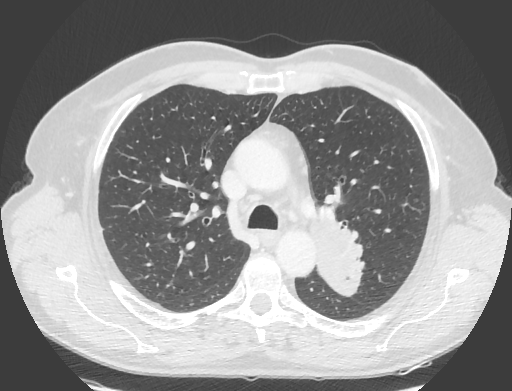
CT of the lungs, axial image, lung window.
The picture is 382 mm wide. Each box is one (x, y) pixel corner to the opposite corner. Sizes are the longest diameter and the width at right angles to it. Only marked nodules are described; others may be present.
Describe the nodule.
This slice shows a solid mass of about 63 x 36 mm in the left upper zone, posteriorly, against the mediastinum or hilum.
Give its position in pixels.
Its bounding box is (308, 217) to (361, 296).